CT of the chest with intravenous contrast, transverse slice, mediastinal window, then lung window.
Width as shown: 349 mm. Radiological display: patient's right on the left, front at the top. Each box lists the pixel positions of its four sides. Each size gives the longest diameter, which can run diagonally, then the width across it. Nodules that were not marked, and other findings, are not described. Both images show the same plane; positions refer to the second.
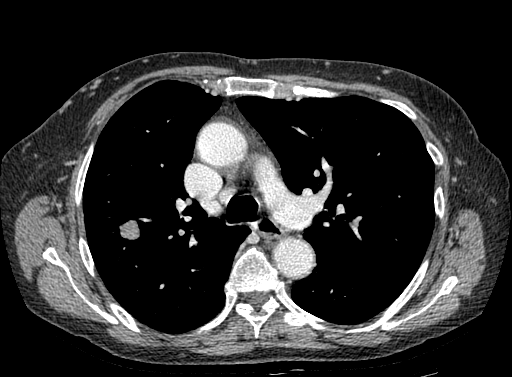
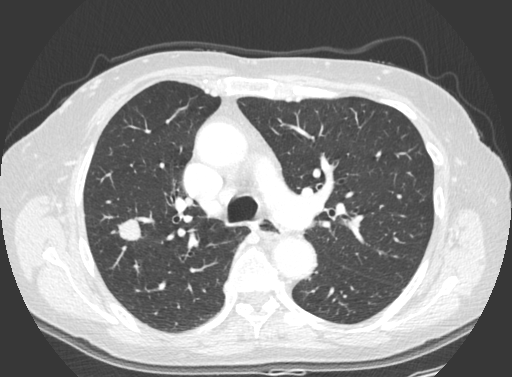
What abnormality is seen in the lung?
Solid nodule in the right lung, surrounded by aerated lung, about 1.6 x 1.6 cm.
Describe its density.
It is of uniform soft-tissue density and hides the vessels within it. On the soft-tissue window it remains visible, about 60 HU.
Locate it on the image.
It lies within left=119, top=219, right=140, bottom=241.